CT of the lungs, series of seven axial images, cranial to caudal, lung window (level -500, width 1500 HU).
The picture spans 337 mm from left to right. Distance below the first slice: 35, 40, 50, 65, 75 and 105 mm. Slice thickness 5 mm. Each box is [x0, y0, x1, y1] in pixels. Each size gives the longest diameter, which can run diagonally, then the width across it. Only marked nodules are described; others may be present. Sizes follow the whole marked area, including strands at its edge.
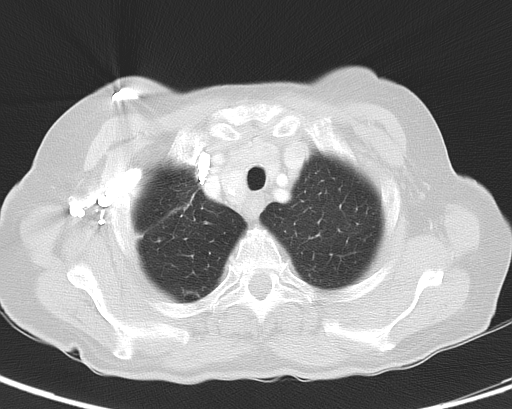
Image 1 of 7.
No nodule is recorded at this level.
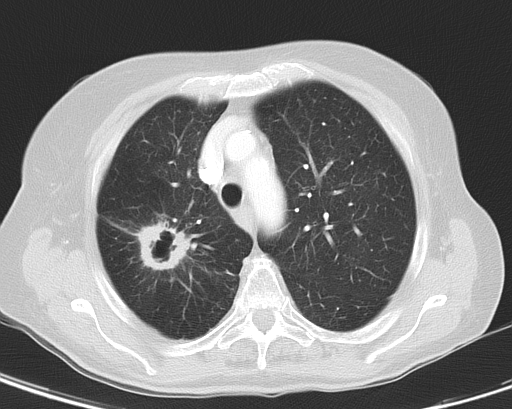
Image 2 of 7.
This slice shows a solid mass of about 35 by 34 mm in the right upper zone. Position: [138, 224, 189, 271].
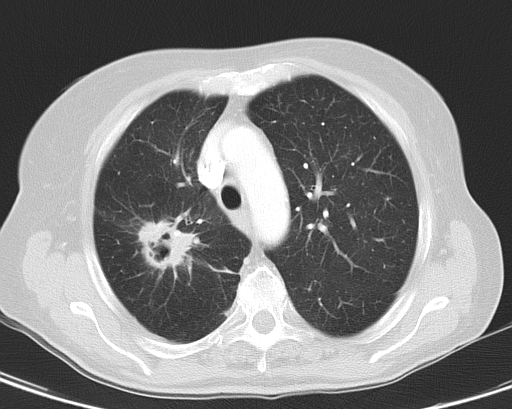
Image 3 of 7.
There is a solid mass in the right upper lung, surrounded by aerated lung, measuring about 37 by 35 mm. A small air space lies inside it, an air bronchogram or a cavity. Position: [140, 220, 194, 268].
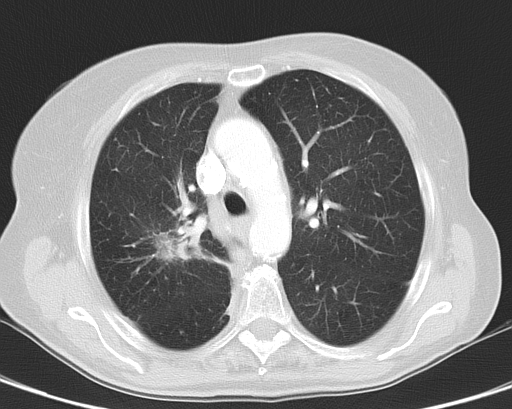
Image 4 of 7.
Solid mass in the right upper lung, about 20 by 16 mm. Position: [153, 234, 175, 261].
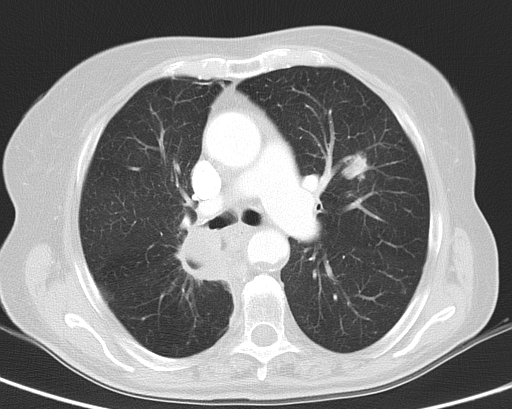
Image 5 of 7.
There is a solid nodule in the left lung, surrounded by aerated lung, measuring about 20 by 15 mm. It is of uniform soft-tissue density and hides the vessels within it. Its bounding box is [343, 153, 367, 179].
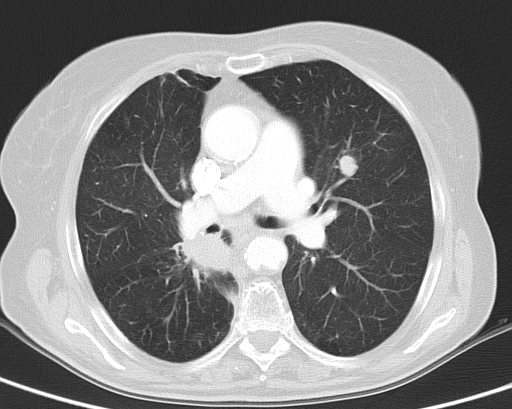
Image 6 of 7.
A solid nodule is seen in the left lung; it measures about 15 by 12 mm on this slice. Location on the image: [340, 157, 357, 177].
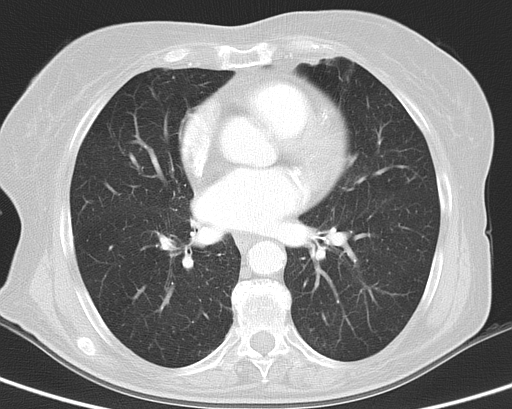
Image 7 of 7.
No nodule is recorded at this level.
Conclusion: Two lesions are seen on these slices, one in each lung.